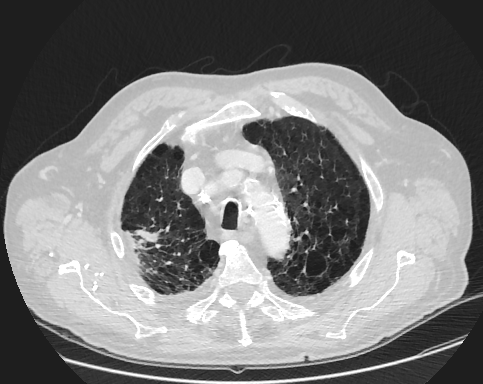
CT of the chest with intravenous contrast, four axial slices from top to bottom, lung window.
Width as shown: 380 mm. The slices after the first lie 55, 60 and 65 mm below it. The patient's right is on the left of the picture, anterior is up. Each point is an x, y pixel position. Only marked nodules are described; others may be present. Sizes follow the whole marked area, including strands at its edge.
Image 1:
No nodule is marked on this slice.
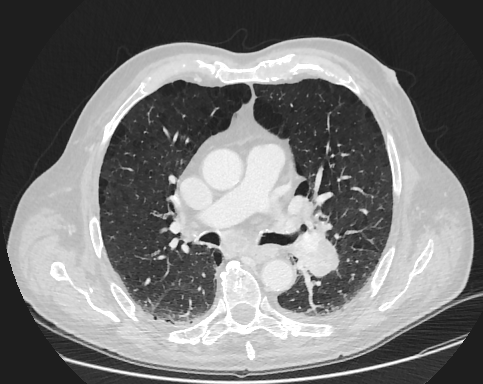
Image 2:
There is a solid mass in the mid zone of the left lung, posteriorly, against the mediastinum or hilum, measuring about 32 x 32 mm. Position: (325, 260).
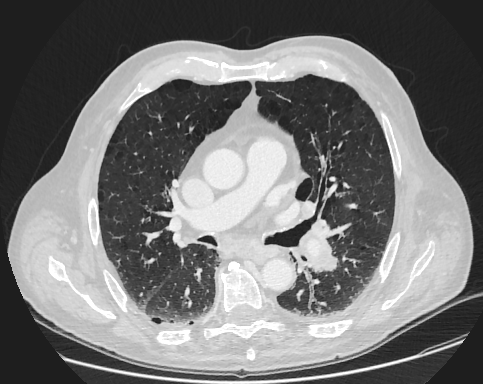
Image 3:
It measures about 26 x 26 mm on this slice. Location on the image: (325, 262).
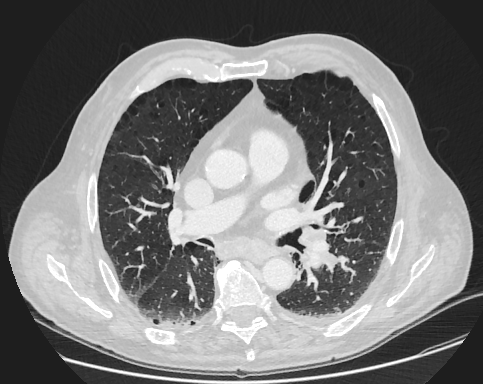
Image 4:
About 16 x 12 mm here. Location on the image: (331, 261).
Impression: Solid mass in the mid zone of the left lung, up to 32 mm on these images.